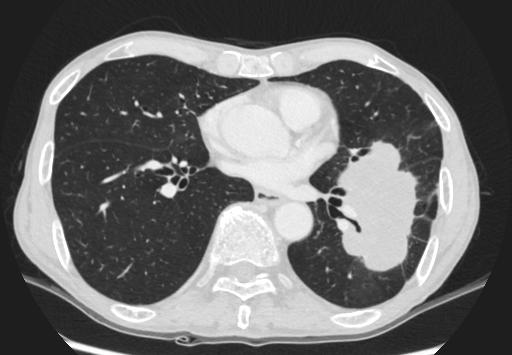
CT of the lungs, contrast-enhanced, transverse slice through the mid lungs, lung window settings.
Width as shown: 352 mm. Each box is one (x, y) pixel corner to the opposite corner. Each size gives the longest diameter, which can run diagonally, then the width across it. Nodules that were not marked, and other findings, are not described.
There is a solid mass in the left mid lung, measuring about 9.0 x 5.4 cm. It is dense throughout, with no ground-glass part. Its bounding box is (338, 141) to (416, 271).